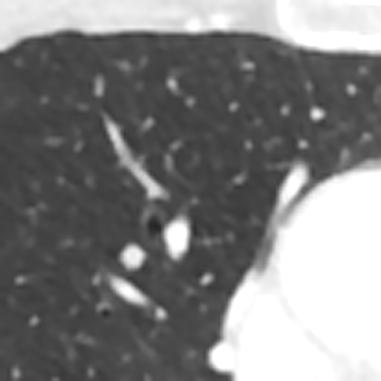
CT of the lungs, targeted axial image, lung window settings.
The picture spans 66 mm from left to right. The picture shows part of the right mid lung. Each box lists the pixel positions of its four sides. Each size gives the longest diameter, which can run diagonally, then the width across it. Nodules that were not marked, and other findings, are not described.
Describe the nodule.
Lung nodule in the right mid zone, surrounded by aerated lung, about 0.5 x 0.4 cm.
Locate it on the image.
Position: left=122, top=244, right=146, bottom=273.